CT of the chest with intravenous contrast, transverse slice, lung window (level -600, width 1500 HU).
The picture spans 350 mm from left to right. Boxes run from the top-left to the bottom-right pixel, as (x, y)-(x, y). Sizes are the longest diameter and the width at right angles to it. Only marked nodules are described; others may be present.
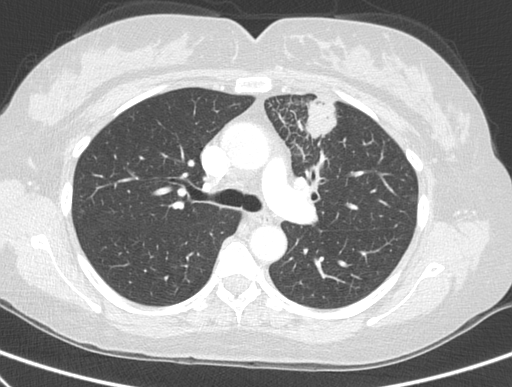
Description: There is a solid nodule in the left lung, anterior, measuring about 26 by 23 mm. Location on the image: (307, 102)-(336, 136).